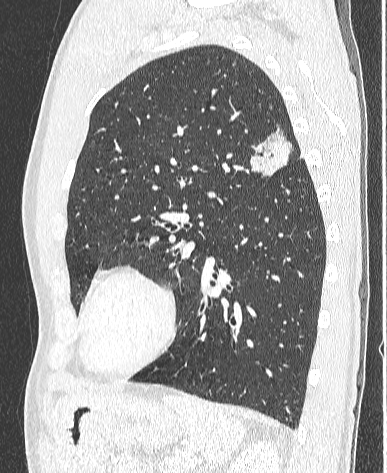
Chest CT, sagittal reformatted image, lung window settings.
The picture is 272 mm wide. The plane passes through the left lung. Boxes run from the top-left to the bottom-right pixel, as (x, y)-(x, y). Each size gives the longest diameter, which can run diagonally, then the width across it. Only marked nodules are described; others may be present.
Mass in the left upper lung, posterior, about 36 x 29 mm. It lies within (249, 132)-(293, 179).